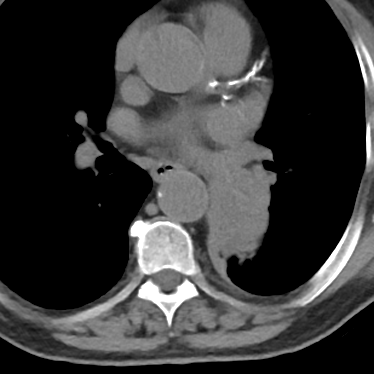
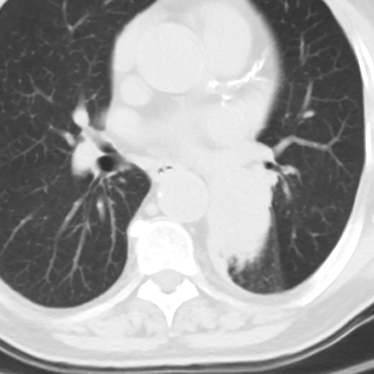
Thoracic CT, targeted transverse slice, shown in a soft-tissue window and a lung window.
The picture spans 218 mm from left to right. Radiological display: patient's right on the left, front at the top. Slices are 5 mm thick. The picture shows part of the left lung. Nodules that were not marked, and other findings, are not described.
FINDINGS: Solid lung mass in the left lung, about 75 x 45 mm. It is dense throughout, with no ground-glass part. On the soft-tissue window it remains visible, about 30 HU.
Conclusion: 75 mm solid lung mass in the left lung.